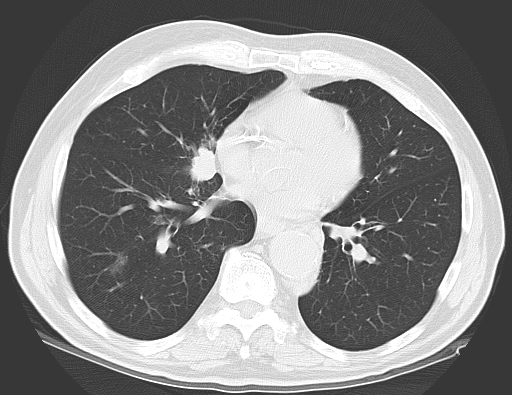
Chest CT, axial slice, lung window settings.
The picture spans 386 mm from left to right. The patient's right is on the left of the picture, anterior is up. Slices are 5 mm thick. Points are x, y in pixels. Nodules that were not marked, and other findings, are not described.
Solid lung mass in the right lung, about 2.8 x 1.9 cm. Location on the image: (204, 168).